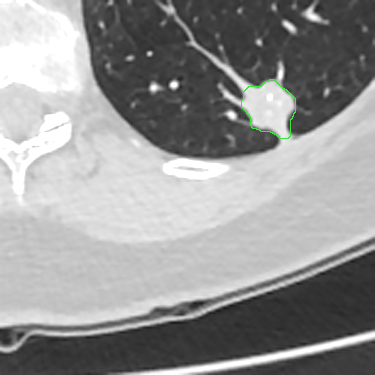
Chest CT, enlarged axial image, lung window.
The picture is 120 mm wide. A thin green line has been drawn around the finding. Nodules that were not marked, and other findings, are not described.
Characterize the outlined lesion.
Solid nodule in the lung, about 2.0 x 1.6 cm.
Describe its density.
It is dense throughout, with no ground-glass part.